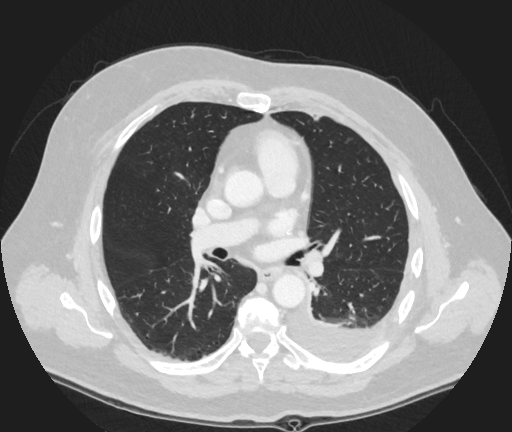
Thoracic CT, series of five axial images, cranial to caudal, lung window settings.
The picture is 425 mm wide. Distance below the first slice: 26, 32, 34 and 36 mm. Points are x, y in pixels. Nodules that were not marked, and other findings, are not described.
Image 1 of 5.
No nodule is recorded at this level.
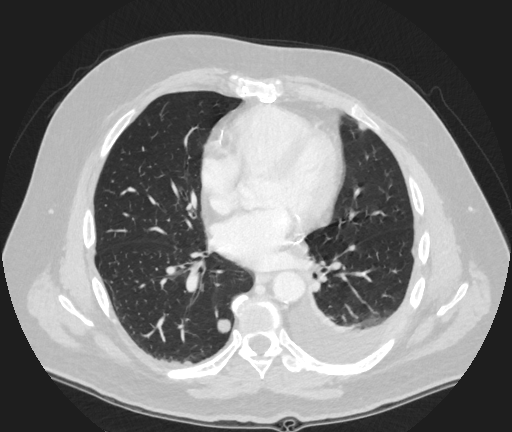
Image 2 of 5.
Solid nodule in the right lung, posteriorly, about 14 by 12 mm. It lies at (224, 325).
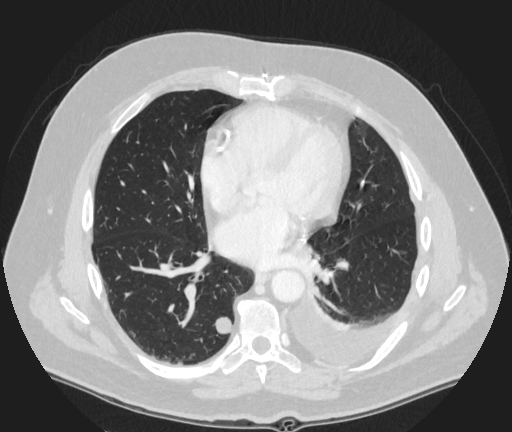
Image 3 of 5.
A solid nodule is seen in the right lung, posterior; it measures about 16 by 15 mm on this slice. It is of uniform soft-tissue density and hides the vessels within it. Position: (223, 326).
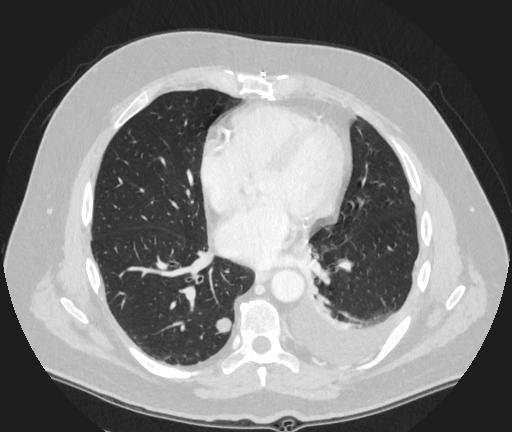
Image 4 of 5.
There is a rounded solid nodule in the right lung, posteriorly, measuring about 15 by 13 mm. It lies at (224, 325).
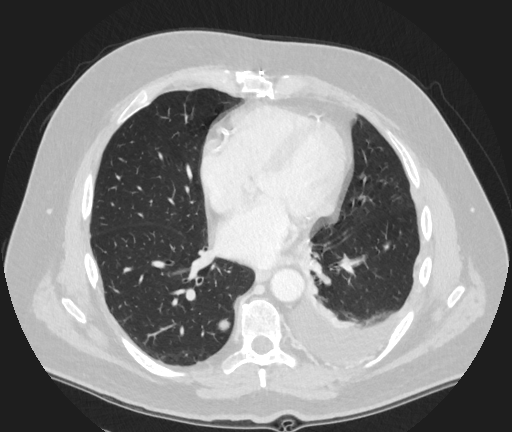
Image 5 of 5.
Solid nodule in the right lung, posteriorly, about 12 by 11 mm. It lies at (223, 326).
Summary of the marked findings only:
Solid nodule in the right lung. It has a volume of about 1.9 mL and a craniocaudal extent of 14 mm.